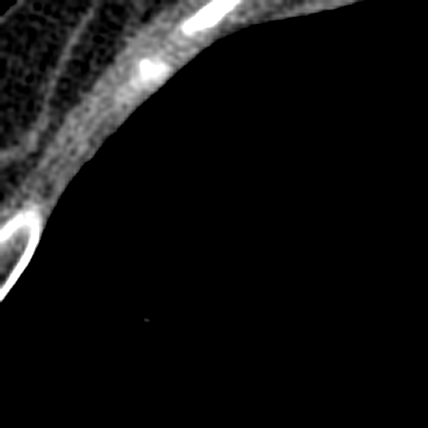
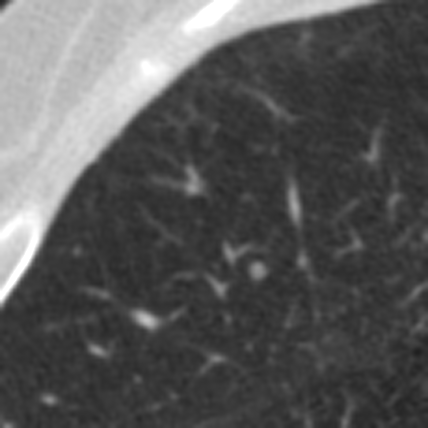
Thoracic CT, one nodule in several planes.
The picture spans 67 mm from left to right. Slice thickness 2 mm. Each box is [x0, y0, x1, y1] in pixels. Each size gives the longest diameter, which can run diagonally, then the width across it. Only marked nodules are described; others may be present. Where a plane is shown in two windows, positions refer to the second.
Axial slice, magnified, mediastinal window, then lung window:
Nodule in the lung, away from the chest wall, about 3 mm. Location on the image: [253, 264, 267, 285].
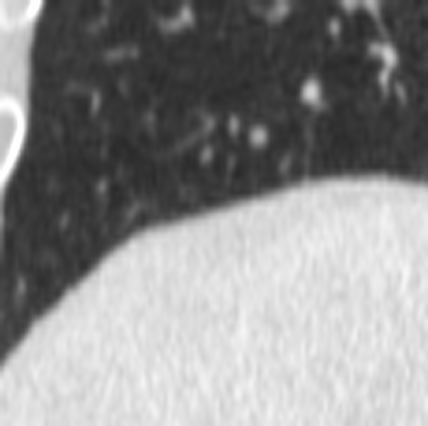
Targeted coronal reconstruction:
Nodule in the lung, about 4 by 2 mm. Its bounding box is [253, 127, 267, 152].
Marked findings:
Nodule in the lung. It is 3 mm at its widest and spans 4 mm craniocaudally.